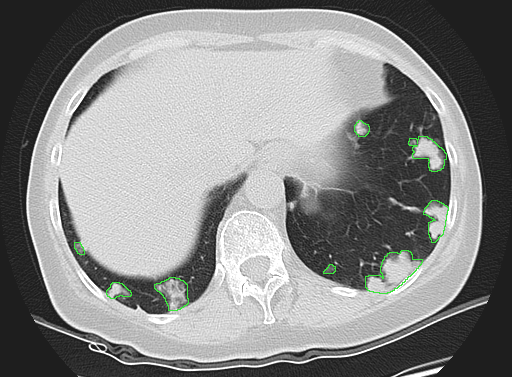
Thoracic CT, axial slice, lung window settings.
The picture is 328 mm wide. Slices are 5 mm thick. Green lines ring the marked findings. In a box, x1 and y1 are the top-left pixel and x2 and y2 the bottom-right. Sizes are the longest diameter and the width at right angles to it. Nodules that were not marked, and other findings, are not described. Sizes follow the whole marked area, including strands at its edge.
At least eight lesions are seen on this slice. (1) 8 x 4 mm pulmonary nodule in the right lower zone, posteriorly, within x1=75 y1=243 x2=83 y2=253. (2) Pulmonary nodule, 15 x 10 mm, in the right lower lung, posteriorly, against the costal pleura, within x1=107 y1=283 x2=130 y2=297. (3) 24 x 20 mm solid pulmonary nodule in the right lower lobe, posteriorly, within x1=155 y1=278 x2=187 y2=309. (4) Pulmonary nodule, 8 x 5 mm, in the left lower zone, posteriorly, within x1=324 y1=265 x2=334 y2=272. (5) 10 x 9 mm pulmonary nodule in the left lower lung, anterior, within x1=355 y1=121 x2=368 y2=135. (6) Solid lung mass, 39 x 22 mm, in the left lower lobe, posterior, within x1=366 y1=251 x2=421 y2=292. (7) Cluster of touching nodules or irregular nodule, 28 x 16 mm, in the left lower lung, within x1=409 y1=137 x2=445 y2=170. (8) 26 x 15 mm solid pulmonary nodule in the left lower lobe, posterior, within x1=424 y1=201 x2=447 y2=241.